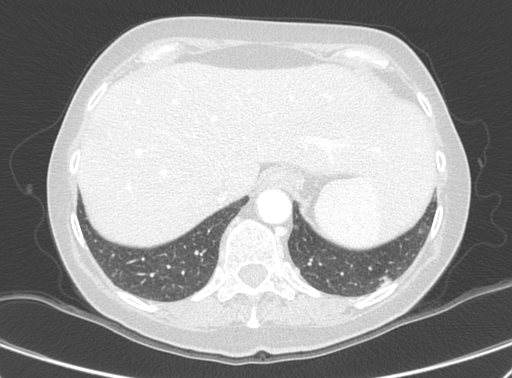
Chest CT, axial image, lung window (level -600, width 1600 HU).
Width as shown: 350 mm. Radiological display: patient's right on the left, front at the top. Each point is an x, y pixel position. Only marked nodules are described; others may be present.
FINDINGS: There is a pulmonary nodule in the left basal zone, posterior, abutting the pleura, measuring about 12 by 7 mm. It lies at (386, 281).
Conclusion: 12 mm pulmonary nodule in the basal zone of the left lung.